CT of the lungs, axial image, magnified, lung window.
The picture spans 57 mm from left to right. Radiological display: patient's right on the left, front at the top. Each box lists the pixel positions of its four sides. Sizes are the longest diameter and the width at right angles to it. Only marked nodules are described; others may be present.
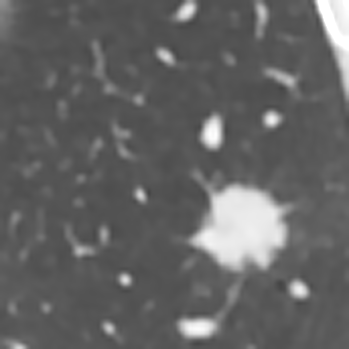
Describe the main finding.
A solid nodule is seen in the lung; it measures about 1.4 x 1.1 cm on this slice.
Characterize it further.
It is of uniform soft-tissue density and hides the vessels within it.
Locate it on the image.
Location on the image: left=200, top=195, right=283, bottom=259.